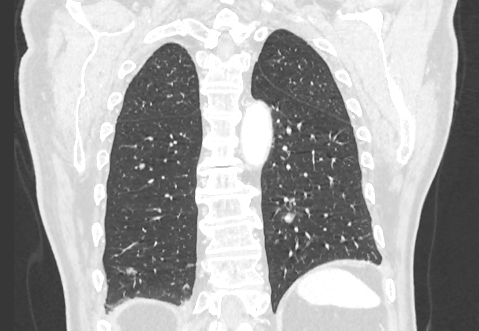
Chest CT with intravenous contrast, coronal reformat, lung window.
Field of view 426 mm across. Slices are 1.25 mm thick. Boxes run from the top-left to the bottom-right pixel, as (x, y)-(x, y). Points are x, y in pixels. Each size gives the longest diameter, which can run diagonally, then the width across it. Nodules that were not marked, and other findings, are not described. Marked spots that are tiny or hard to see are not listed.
On this image: This plane shows at least two nodules. (1) 0.4 x 0.4 cm solid nodule in the mid zone of the right lung, at (142, 165). (2) 0.9 x 0.7 cm solid nodule in the left lower lobe, within (285, 213)-(294, 220).
Summary: Multiple pulmonary nodules in both lungs, up to 0.9 cm here.